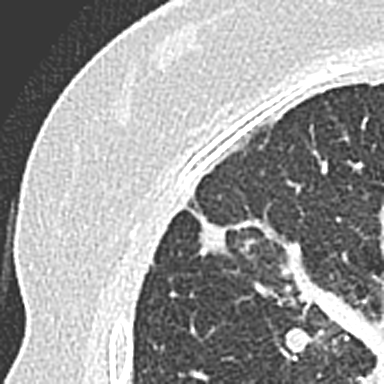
CT of the chest, eight magnified axial slices from top to bottom, lung window settings.
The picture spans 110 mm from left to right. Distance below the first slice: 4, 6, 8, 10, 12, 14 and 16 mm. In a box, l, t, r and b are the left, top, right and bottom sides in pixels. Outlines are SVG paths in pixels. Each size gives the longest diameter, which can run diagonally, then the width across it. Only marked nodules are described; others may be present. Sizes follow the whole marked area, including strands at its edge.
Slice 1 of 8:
This slice shows two pulmonary nodules. (1) Solid nodule, 13 x 10 mm, within l=197, t=221, r=227, b=259. (2) Nodule, 8 mm, within l=287, t=330, r=308, b=356.
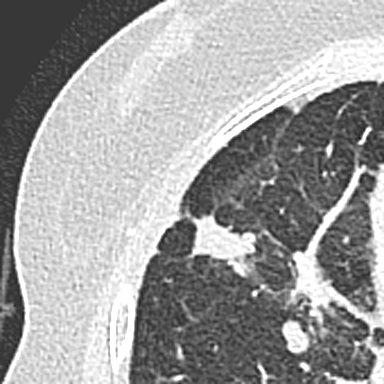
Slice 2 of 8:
This slice shows at least three nodules. (1) Cluster of touching nodules or irregular nodule, 19 x 15 mm, within l=192, t=212, r=254, b=259. (2) 10 x 7 mm nodule, surrounded by aerated lung, within l=282, t=321, r=308, b=354. (3) Nodule, 18 x 12 mm, surrounded by aerated lung, within l=295, t=253, r=338, b=315.
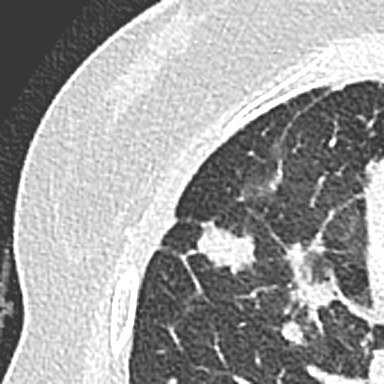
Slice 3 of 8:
This slice shows at least three nodules. (1) 19 x 14 mm solid nodule, within l=199, t=221, r=256, b=276. (2) Nodule, 8 x 5 mm, within l=282, t=321, r=302, b=344. (3) 20 x 10 mm irregular nodule or cluster of touching nodules, surrounded by aerated lung, outline M297 244L290 248L289 258L296 266L298 298L307 308H324L333 299L331 285L323 280L305 282L302 279L299 266L304 258V249Z.
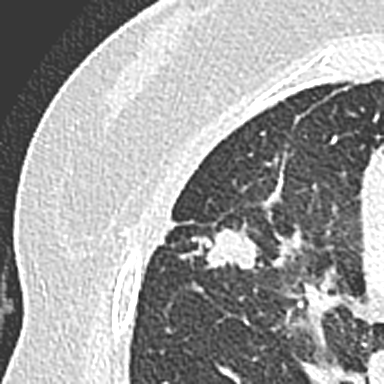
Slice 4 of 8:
This slice shows two pulmonary nodules. (1) Solid nodule, 15 x 14 mm, within l=208, t=230, r=257, b=270. (2) Nodule, 6 x 4 mm, within l=281, t=239, r=295, b=256.
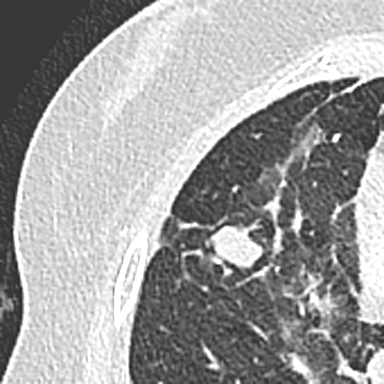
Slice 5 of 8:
This slice shows two pulmonary nodules. (1) Solid nodule, 15 x 10 mm, within l=215, t=228, r=263, b=268. (2) Nodule, 8 x 6 mm, within l=309, t=294, r=336, b=317.
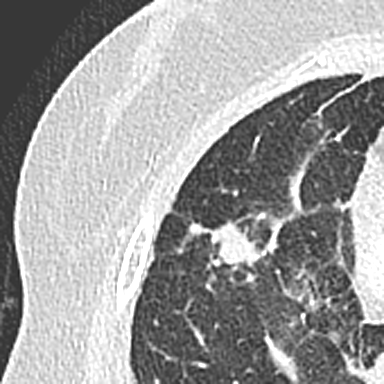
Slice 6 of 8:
Irregular nodule or cluster of touching nodules in the lung, about 22 x 14 mm. It is dense throughout, with no ground-glass part. Location on the image: l=190, t=221, r=263, b=266.
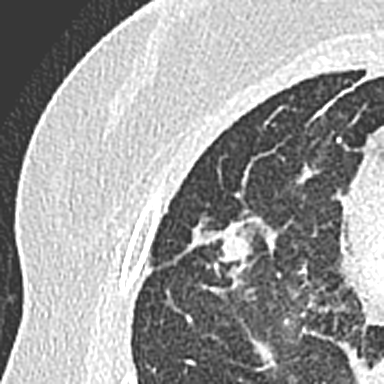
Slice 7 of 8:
There is a solid nodule in the lung, measuring about 9 mm. It is larger on the slices above. Location on the image: l=221, t=235, r=250, b=261.
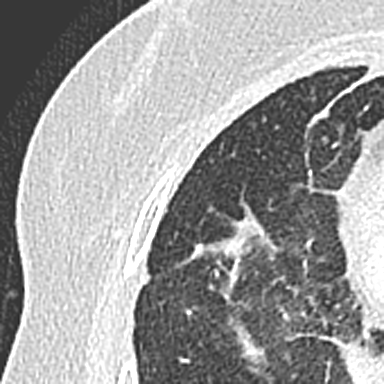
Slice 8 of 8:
Cluster of touching nodules or irregular nodule in the lung, about 14 x 8 mm. It is larger on the slices above. Its bounding box is l=224, t=213, r=259, b=257.
Impression: These slices show multiple nodules.